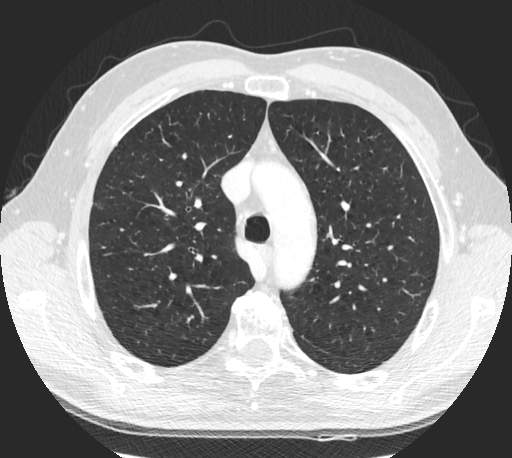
Chest CT with intravenous contrast, four axial slices from top to bottom, lung window (level -550, width 1400 HU).
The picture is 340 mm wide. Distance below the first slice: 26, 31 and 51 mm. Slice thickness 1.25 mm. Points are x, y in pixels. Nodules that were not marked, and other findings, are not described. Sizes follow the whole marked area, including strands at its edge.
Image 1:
No marked nodule on this slice.
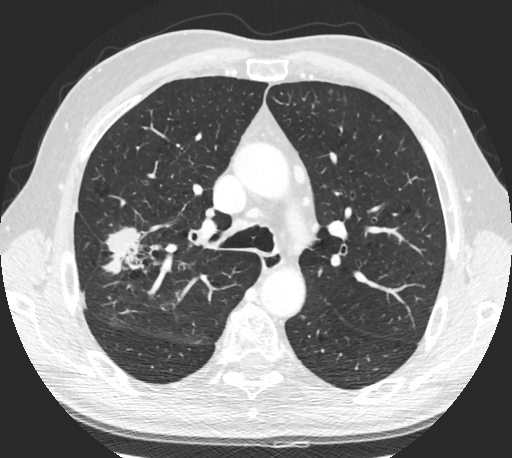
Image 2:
This slice shows a solid mass of about 33 by 22 mm in the right mid zone. Position: (123, 242).
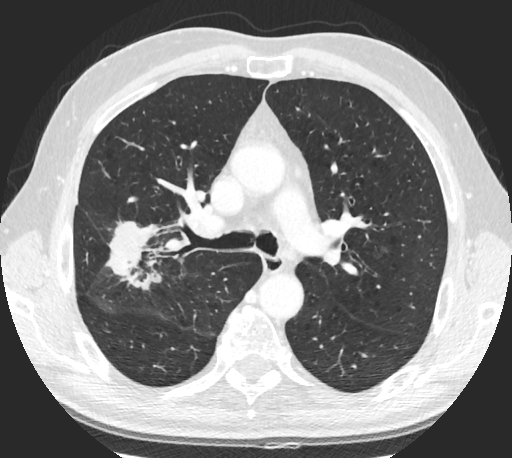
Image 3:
Irregular solid mass in the right mid lung, about 47 by 40 mm. It is dense throughout, with no ground-glass part. Position: (126, 247).
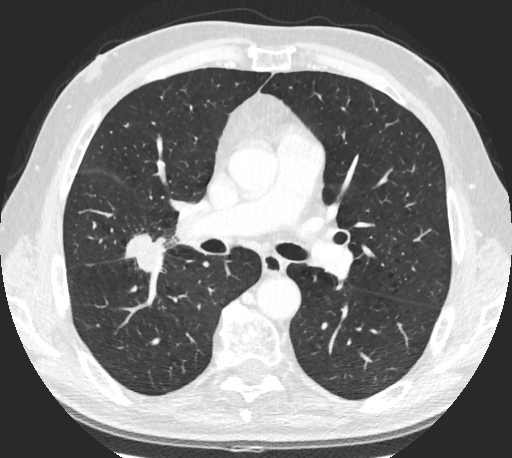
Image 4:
A solid nodule is seen in the right mid lung; it measures about 28 by 26 mm on this slice. Position: (149, 256).
IMPRESSION: Solid mass in the mid zone of the right lung, up to 47 mm on these images.